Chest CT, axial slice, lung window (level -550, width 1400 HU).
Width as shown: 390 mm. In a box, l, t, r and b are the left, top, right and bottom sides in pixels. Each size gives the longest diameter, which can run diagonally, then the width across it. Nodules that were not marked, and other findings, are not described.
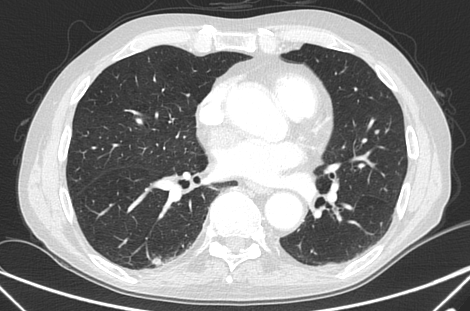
- Findings: Solid lung nodule in the right lung, posterior, about 9 mm.
- Position: It lies within l=152, t=258, r=162, b=266.